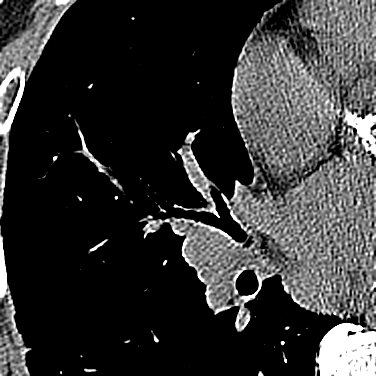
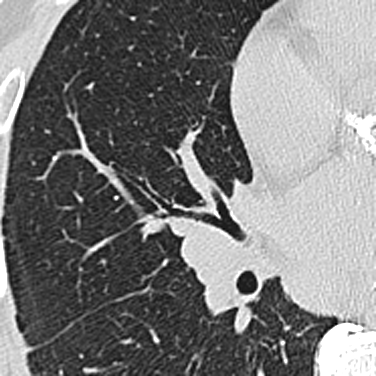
Thoracic CT, several views of one mass.
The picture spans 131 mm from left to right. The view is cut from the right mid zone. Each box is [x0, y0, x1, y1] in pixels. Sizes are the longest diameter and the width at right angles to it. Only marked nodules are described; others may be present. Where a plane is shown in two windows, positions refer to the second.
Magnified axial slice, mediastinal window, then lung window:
A solid mass is seen in the right mid lung, abutting the mediastinal or hilar structures; it measures about 3.0 x 2.1 cm on this slice. On the soft-tissue window it remains visible, about 40 HU. Location on the image: [182, 224, 250, 308].
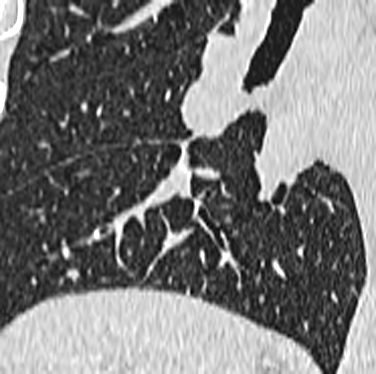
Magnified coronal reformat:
There is a solid mass in the right mid zone, measuring about 2.4 x 2.2 cm. It lies within [182, 79, 248, 139].
Impression: Solid mass in the right mid lung. It measures 3.0 x 2.1 cm on its widest slice and 21 mm from top to bottom, volume about 5.9 mL.